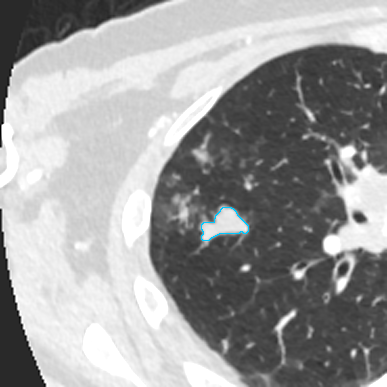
Chest CT, targeted transverse slice, lung window.
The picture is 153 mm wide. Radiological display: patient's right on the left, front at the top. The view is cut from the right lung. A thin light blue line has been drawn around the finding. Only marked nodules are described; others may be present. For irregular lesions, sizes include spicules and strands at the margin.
FINDINGS: This slice shows an irregularly shaped solid nodule of about 18 x 11 mm in the right lung, surrounded by aerated lung.